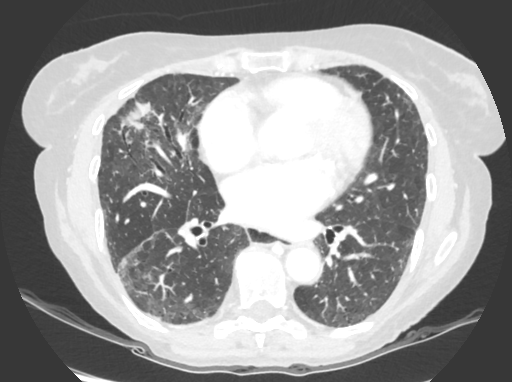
CT of the chest, series of five axial images, cranial to caudal, lung window (level -600, width 1500 HU).
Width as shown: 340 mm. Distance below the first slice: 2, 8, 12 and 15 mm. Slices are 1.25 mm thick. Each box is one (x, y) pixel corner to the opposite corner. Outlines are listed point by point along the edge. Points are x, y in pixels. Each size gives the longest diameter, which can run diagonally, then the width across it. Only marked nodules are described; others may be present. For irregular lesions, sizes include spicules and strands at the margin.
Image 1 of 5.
There is a solid nodule in the lower zone of the right lung, anteriorly, measuring about 15 by 9 mm. This slice passes near its upper edge. Its bounding box is (131, 103) to (149, 118).
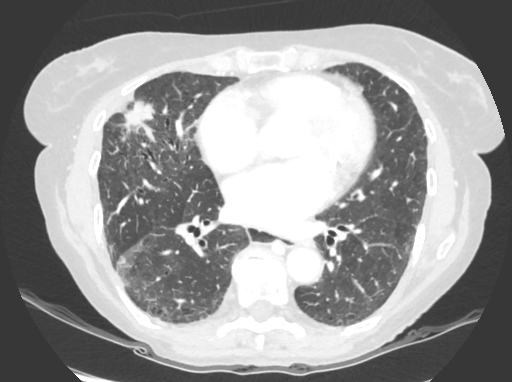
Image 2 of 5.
This slice shows a solid nodule of about 22 by 16 mm in the right lower zone, anteriorly. It lies within (125, 102) to (153, 130).
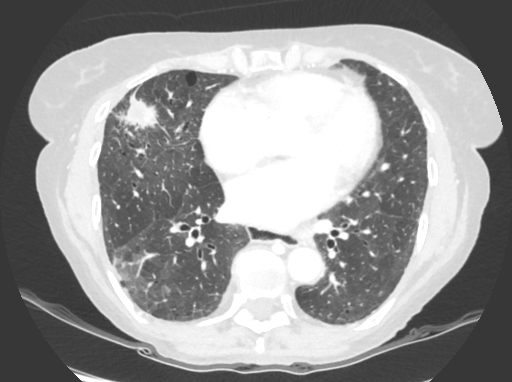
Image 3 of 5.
There is an irregular solid nodule in the right lower lung, anterior, measuring about 25 by 22 mm. Location on the image: (121, 93) to (157, 127).
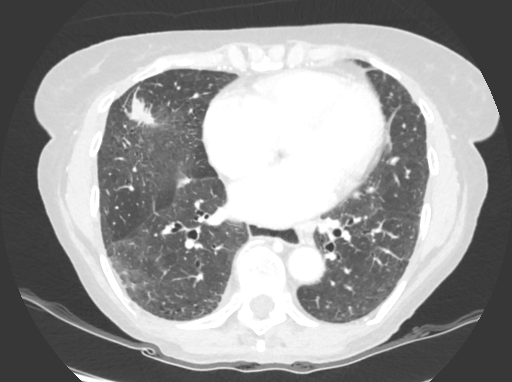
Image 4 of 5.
A solid nodule is seen in the lower zone of the right lung, anteriorly; it measures about 23 by 13 mm on this slice. It lies within (129, 95) to (153, 123).
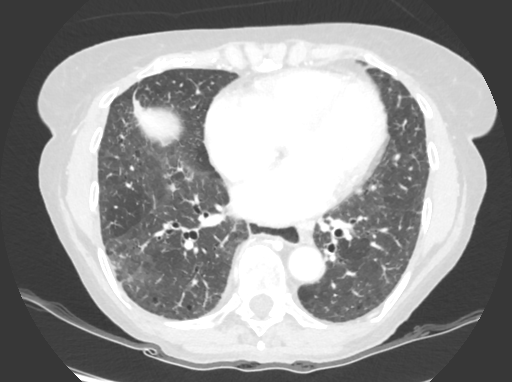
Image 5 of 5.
This slice shows a solid nodule of about 14 by 9 mm in the lower zone of the right lung, anterior. This slice passes near its lower edge. Outline: 134,99 135,113 139,119 141,115 147,110 141,108 138,102.
Impression: Solid nodule in the lower zone of the right lung. It has a volume of about 3.3 mL and a craniocaudal extent of 19 mm.